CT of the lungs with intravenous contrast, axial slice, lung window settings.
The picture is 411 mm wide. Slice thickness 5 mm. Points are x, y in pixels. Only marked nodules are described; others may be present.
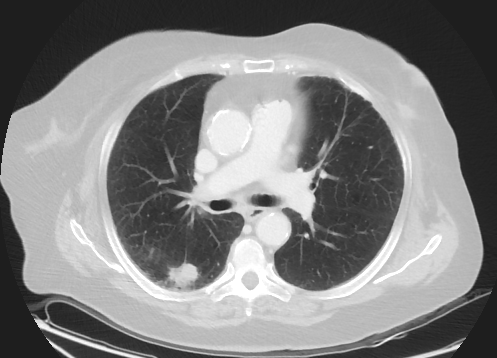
On this image: This slice shows a solid mass of about 27 x 21 mm in the mid zone of the right lung, posteriorly. Location on the image: (186, 275).